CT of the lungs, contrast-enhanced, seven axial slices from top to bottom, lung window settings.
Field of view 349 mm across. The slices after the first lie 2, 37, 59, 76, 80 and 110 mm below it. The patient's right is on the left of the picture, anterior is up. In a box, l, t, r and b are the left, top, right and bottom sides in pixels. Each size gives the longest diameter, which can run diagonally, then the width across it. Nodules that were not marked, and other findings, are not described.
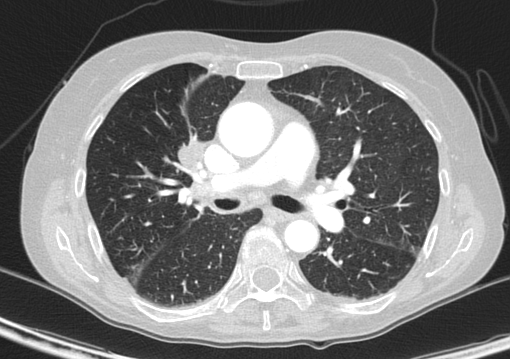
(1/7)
There is a solid nodule in the mid zone of the right lung, against the mediastinum or hilum, measuring about 19 by 17 mm. It is dense throughout, with no ground-glass part. Position: l=178, t=143, r=203, b=168.
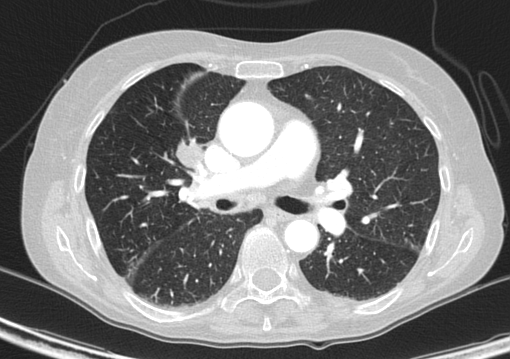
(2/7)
This slice shows a solid nodule of about 19 by 17 mm in the right mid lung, against the mediastinum or hilum. Position: l=177, t=143, r=203, b=167.
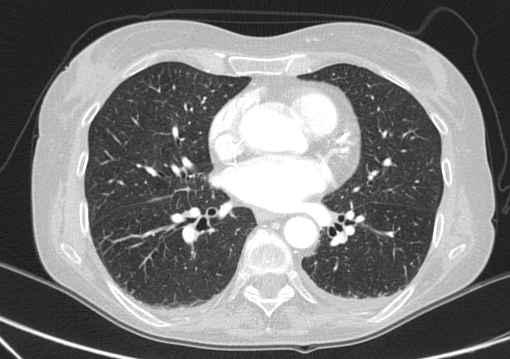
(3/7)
No nodule is recorded at this level.
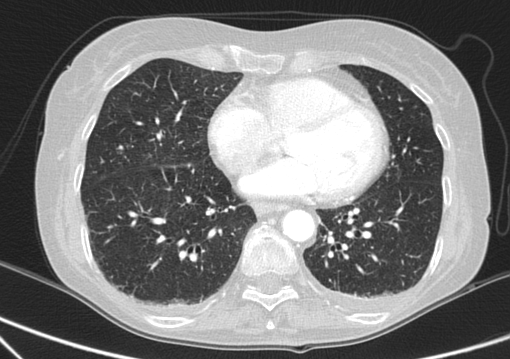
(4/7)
No nodule is recorded at this level.
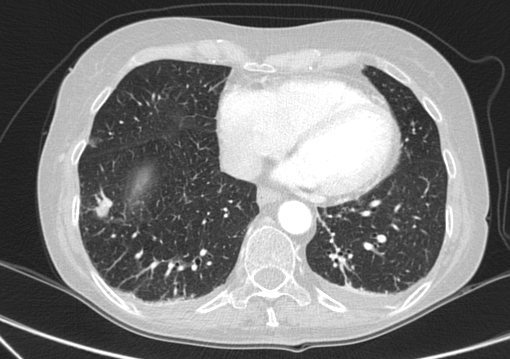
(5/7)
A solid nodule is seen in the right lower lobe; it measures about 10 by 9 mm on this slice. Position: l=96, t=204, r=108, b=216.
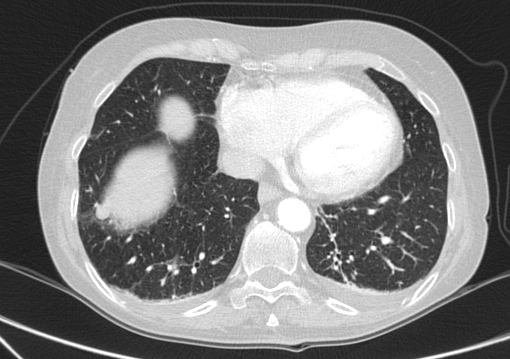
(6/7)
This slice shows a solid nodule of about 10 by 9 mm in the right lower lobe. Location on the image: l=96, t=205, r=108, b=218.
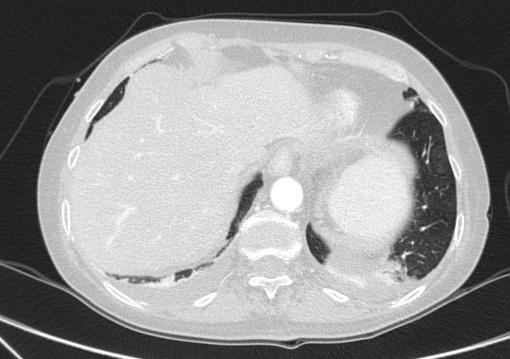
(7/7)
No nodule is recorded at this level.
Summary: These slices show two nodules in the right lung.